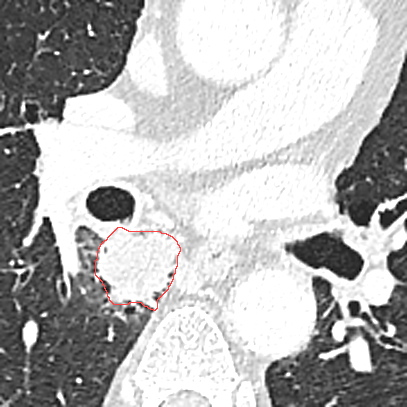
Chest CT, enlarged axial image, lung window settings.
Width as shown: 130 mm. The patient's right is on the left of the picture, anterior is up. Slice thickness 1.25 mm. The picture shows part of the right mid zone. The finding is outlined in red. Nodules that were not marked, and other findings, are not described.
There is a solid mass in the mid zone of the right lung, abutting the mediastinal or hilar structures, measuring about 28 by 27 mm. It is of uniform soft-tissue density and hides the vessels within it.